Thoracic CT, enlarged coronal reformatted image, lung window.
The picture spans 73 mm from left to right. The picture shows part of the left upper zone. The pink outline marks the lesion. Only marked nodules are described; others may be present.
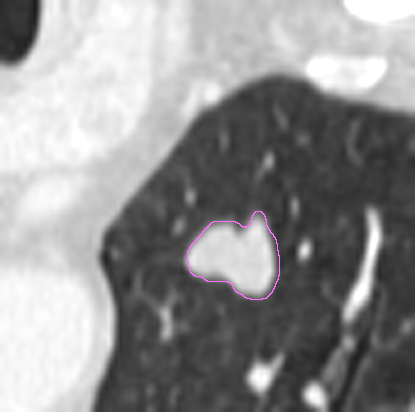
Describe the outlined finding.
There is a solid nodule in the upper zone of the left lung, measuring about 16 x 15 mm.
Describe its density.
It is of uniform soft-tissue density and hides the vessels within it.